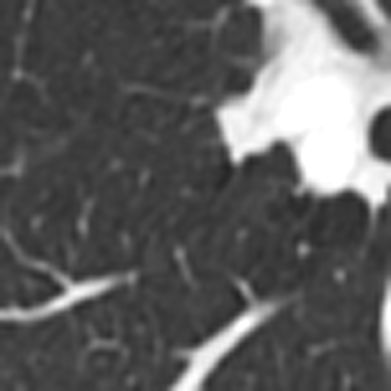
CT of the chest, targeted axial image, lung window settings.
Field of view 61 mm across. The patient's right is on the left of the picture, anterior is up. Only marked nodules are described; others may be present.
This slice shows a solid nodule of about 10 by 9 mm in the lung, abutting the mediastinal or hilar structures.